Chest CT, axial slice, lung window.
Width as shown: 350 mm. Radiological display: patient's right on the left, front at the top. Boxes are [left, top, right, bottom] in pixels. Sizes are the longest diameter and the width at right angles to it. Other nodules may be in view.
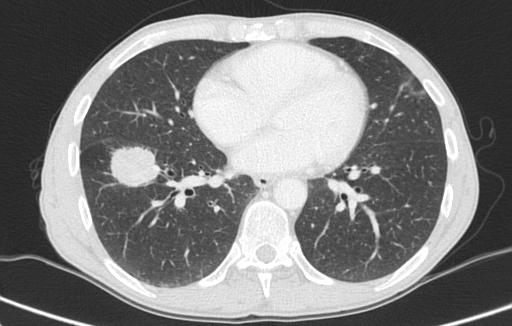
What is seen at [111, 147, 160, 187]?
Solid mass in the right lung, surrounded by aerated lung, about 3.5 x 2.8 cm. It is dense throughout, with no ground-glass part.